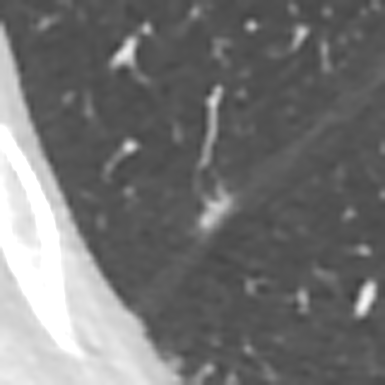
CT of the chest, transverse slice, magnified, lung window.
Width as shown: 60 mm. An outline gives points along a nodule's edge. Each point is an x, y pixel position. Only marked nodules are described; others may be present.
{"findings": "Subsolid nodule in the lung, about 0.8 x 0.4 cm.", "position": "Its outline runs through (231, 195) (218, 193) (203, 209) (199, 234) (211, 233) (235, 202)."}